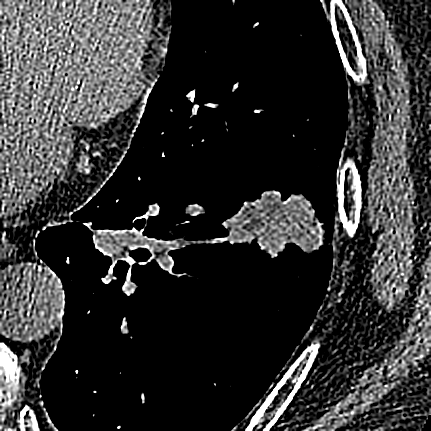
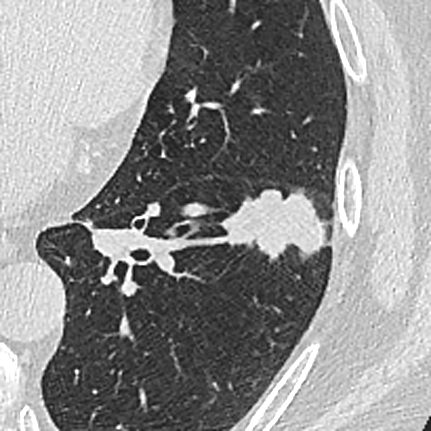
Chest CT, one mass in several planes.
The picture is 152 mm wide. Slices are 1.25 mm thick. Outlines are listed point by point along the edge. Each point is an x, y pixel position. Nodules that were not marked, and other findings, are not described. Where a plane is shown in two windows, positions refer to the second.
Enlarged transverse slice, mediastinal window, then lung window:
A lobulated or irregular solid mass is seen in the lung; it measures about 3.8 x 2.6 cm on this slice. On the soft-tissue window it remains visible, about 20 HU. Its edge follows 220,222 230,245 255,242 272,261 289,245 307,260 318,253 325,242 321,218 300,191 286,202 277,193 266,191.
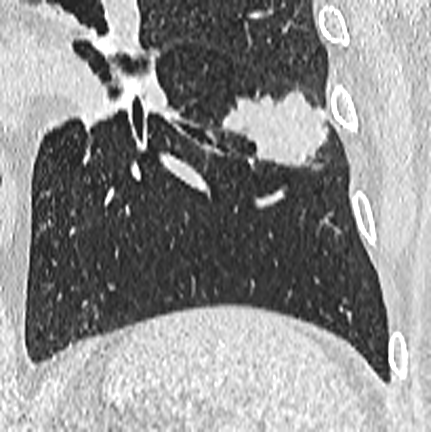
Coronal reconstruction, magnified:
At this level it is about 3.7 x 2.5 cm. Its outline runs through 326,117 303,96 291,96 285,103 257,97 238,99 222,125 253,141 257,155 299,165 322,145.
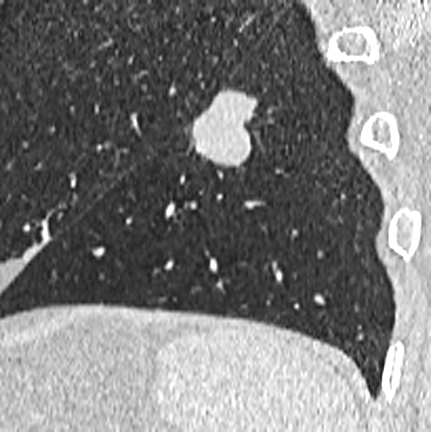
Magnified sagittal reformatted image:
It measures about 2.7 x 2.4 cm on this plane. Its edge follows 219,96 210,110 196,118 196,140 208,161 236,165 251,154 253,139 248,134 247,123 252,118 255,100 246,96.
IMPRESSION: Solid mass in the lung. It measures 3.8 x 2.6 cm on its widest slice and 25 mm from top to bottom, volume about 10 mL. A lung mass over 3 cm is treated as cancer until proven otherwise and usually needs PET/CT and tissue sampling.